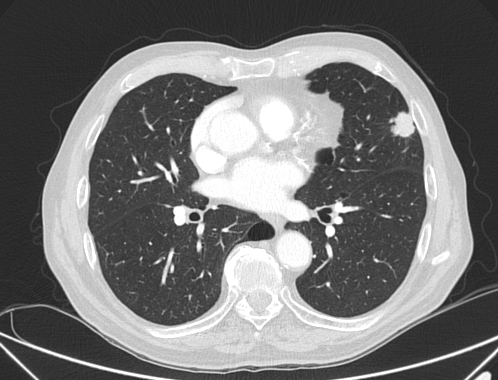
Chest CT, contrast-enhanced, axial slice, lung window settings.
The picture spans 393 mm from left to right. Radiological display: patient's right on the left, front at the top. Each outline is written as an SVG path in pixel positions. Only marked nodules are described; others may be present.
A solid nodule is seen in the mid zone of the left lung, anterior, abutting the pleura; it measures about 19 x 18 mm on this slice. It is dense throughout, with no ground-glass part. Its edge follows M400 113L395 119L397 125L395 126L394 132L396 134L399 133L403 136L408 135L413 131V126L411 124L412 121L410 115Z.